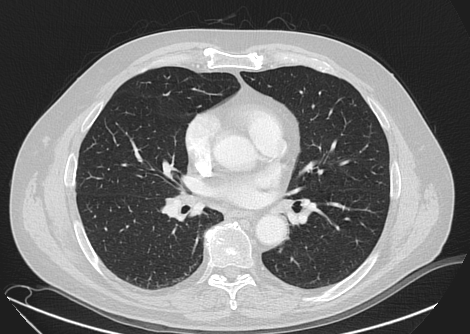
CT of the lungs with intravenous contrast, five axial slices from top to bottom, lung window (level -450, width 1500 HU).
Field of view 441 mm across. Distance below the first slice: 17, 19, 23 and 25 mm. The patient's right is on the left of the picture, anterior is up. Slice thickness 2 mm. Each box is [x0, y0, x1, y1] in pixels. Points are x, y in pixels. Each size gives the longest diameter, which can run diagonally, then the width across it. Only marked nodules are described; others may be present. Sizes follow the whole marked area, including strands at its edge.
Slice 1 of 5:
No nodule is recorded at this level.
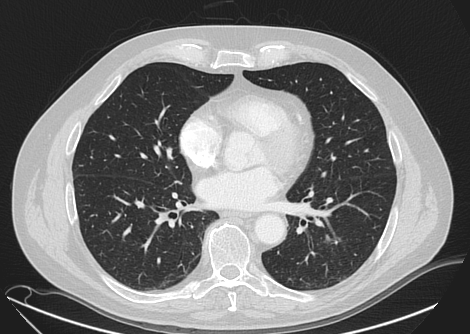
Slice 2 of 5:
A solid lesion is seen in the left lung, posteriorly; it measures about 8 by 4 mm on this slice. Location on the image: (328, 238).
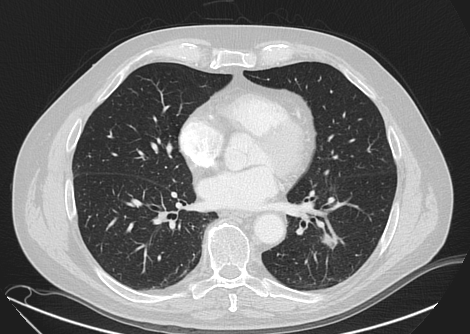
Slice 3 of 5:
This slice shows a solid lesion of about 14 by 10 mm in the left lung, posterior. It lies within [323, 234, 333, 246].
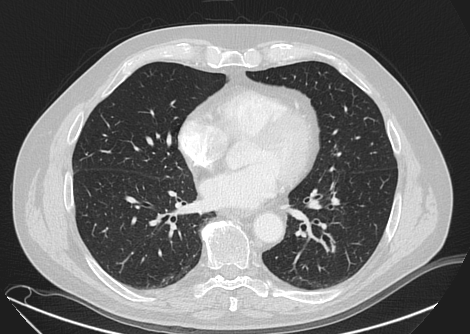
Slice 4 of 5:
A solid lesion is seen in the left lung, posterior, away from the chest wall; it measures about 21 by 14 mm on this slice. Location on the image: [320, 233, 336, 252].
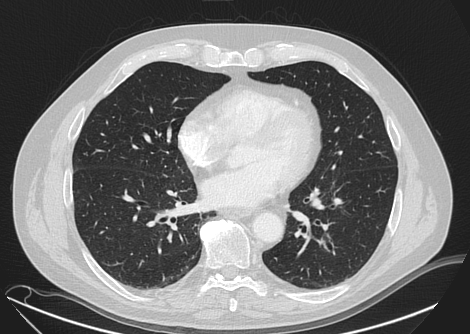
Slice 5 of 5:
This slice shows a solid lesion of about 19 by 10 mm in the left lung, posteriorly. Position: [321, 234, 334, 253].
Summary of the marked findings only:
Solid lesion in the left lung, up to 21 mm on these images.